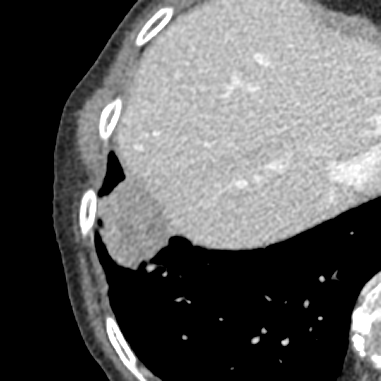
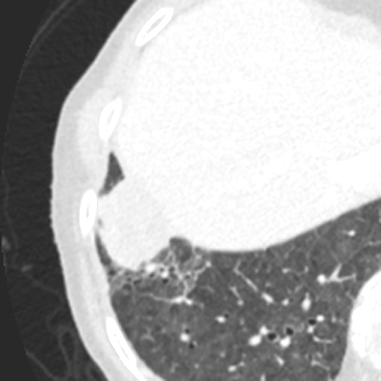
Thoracic CT, magnified axial slice, shown in a soft-tissue window and a lung window.
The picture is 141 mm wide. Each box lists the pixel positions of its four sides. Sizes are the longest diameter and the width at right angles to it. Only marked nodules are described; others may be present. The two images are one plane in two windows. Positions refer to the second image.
This slice shows a solid lesion of about 3.7 x 2.9 cm in the lung. It is of uniform soft-tissue density and hides the vessels within it. On the soft-tissue window it remains visible, about 80 HU. Location on the image: left=98, top=172, right=177, bottom=272.